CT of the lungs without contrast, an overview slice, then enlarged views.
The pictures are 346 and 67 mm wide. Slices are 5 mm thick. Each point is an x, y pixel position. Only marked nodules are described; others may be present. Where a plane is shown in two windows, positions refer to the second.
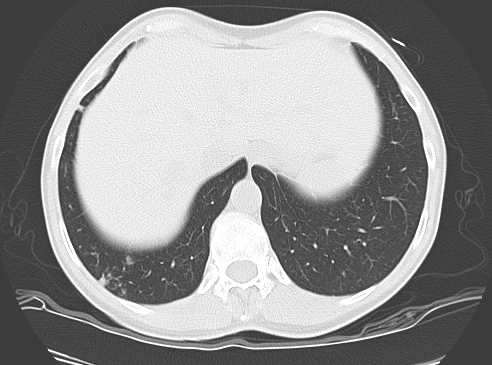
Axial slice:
At least five nodules are seen on this slice. (1) 0.6 x 0.5 cm pulmonary nodule in the right lower lung, anteriorly, in contact with the chest wall pleura, at (81, 109). (2) Irregular nodule or cluster of touching nodules, 1.2 x 0.9 cm, in the right lower lobe, posterior, in contact with the chest wall pleura, at (103, 281). (3) 0.4 x 0.4 cm pulmonary nodule in the right lower lobe, posterior, at (117, 279). (4) 0.9 x 0.6 cm cluster of touching nodules or irregular nodule in the right lower lobe, posteriorly, at (124, 291). (5) 0.8 x 0.6 cm pulmonary nodule in the lower zone of the right lung, posteriorly, at (129, 262).
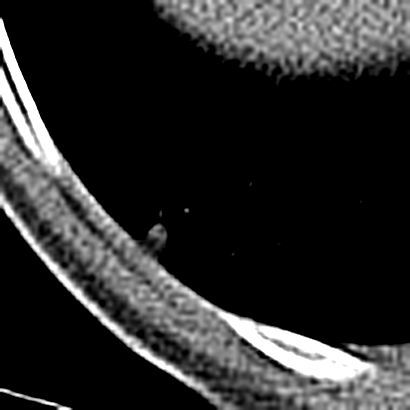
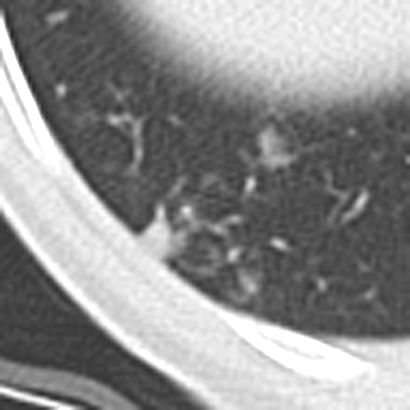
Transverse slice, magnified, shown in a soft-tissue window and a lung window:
This slice shows at least four nodules. (1) Irregular nodule or cluster of touching nodules, 1.2 x 0.9 cm, in the right lower lobe, against the costal pleura, at (161, 241). (2) Pulmonary nodule, 0.5 x 0.4 cm, in the right lung, at (221, 230). (3) Cluster of touching nodules or irregular nodule, 1.0 x 0.6 cm, in the right lung, at (253, 282). (4) 0.8 x 0.6 cm pulmonary nodule in the right lung, at (275, 159).
Conclusion: Multiple pulmonary nodules in the right lung.